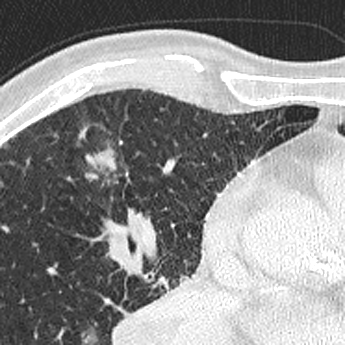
Chest CT, four magnified axial slices from top to bottom, lung window.
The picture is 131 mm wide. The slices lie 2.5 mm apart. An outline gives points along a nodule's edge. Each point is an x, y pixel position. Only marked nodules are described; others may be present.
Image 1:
This slice shows a solid mass of about 10 by 9 mm in the lung. This slice passes near its upper edge. Its edge follows 110,147 103,150 95,158 95,162 108,173 114,173 118,166 116,153.
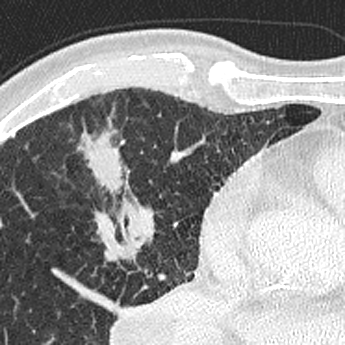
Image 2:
This slice shows a solid mass of about 27 by 18 mm in the lung. Outline: 82,132 78,141 78,153 97,183 104,190 118,194 123,188 123,160 121,150 116,145 118,131 115,128 106,128 97,135.
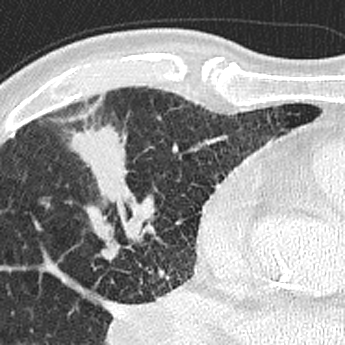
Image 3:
A solid mass is seen in the lung, subpleural; it measures about 33 by 20 mm on this slice. Its edge follows 80,130 73,137 70,145 85,167 99,196 110,203 128,203 133,191 127,178 127,147 124,138 118,129 109,123.
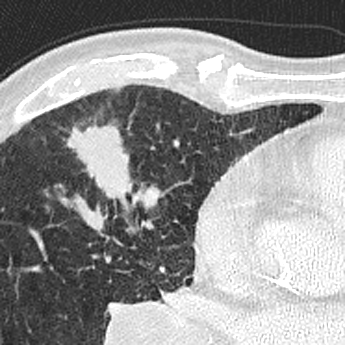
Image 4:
Solid mass in the lung, peripheral, about 37 by 21 mm. Outline: 74,124 67,136 65,149 105,194 126,207 129,204 127,195 131,191 129,155 123,150 121,134 111,124 98,124 84,130.
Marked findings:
Solid mass in the lung, up to 37 mm on these images.